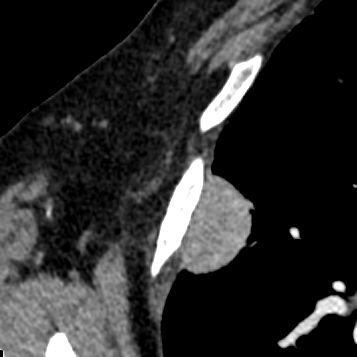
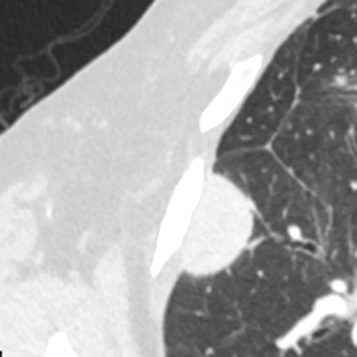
Chest CT, axial slice, magnified, mediastinal window, then lung window.
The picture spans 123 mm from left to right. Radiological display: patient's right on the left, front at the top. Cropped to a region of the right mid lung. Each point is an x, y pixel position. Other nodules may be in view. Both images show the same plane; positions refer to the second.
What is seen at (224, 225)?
Solid mass in the right mid zone, against the costal pleura, about 37 x 23 mm. It is dense throughout, with no ground-glass part. On the soft-tissue window it remains visible, about 70 HU.